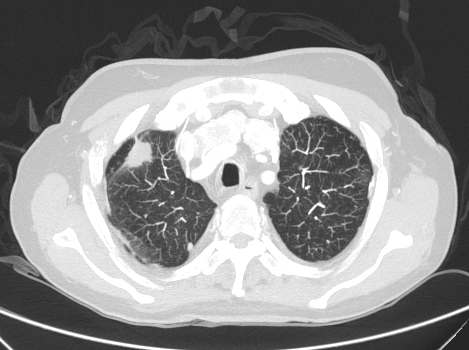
CT of the chest, 10 mm axial MIP, lung window settings.
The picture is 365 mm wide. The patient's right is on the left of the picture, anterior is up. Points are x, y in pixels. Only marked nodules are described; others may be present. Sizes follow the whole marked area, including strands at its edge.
{"findings": "This projection shows a lobulated or irregular solid nodule of about 30 x 27 mm in the right upper lobe, anterior.", "position": "(141, 152).", "impression": "30 mm solid nodule in the right upper lobe."}